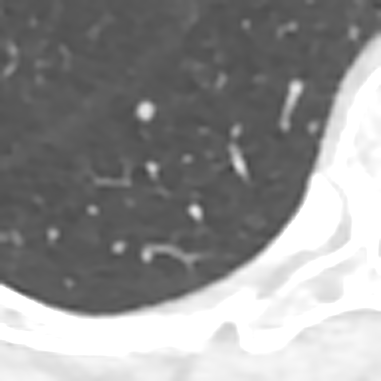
Chest CT, axial image, magnified, lung window (level -600, width 1500 HU).
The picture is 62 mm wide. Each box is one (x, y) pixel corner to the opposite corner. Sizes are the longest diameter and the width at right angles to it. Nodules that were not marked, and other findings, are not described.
FINDINGS: This slice shows a nodule of about 4 mm in the lung, surrounded by aerated lung. It lies within (139, 103) to (157, 122).
Impression: 4 mm nodule in the lung.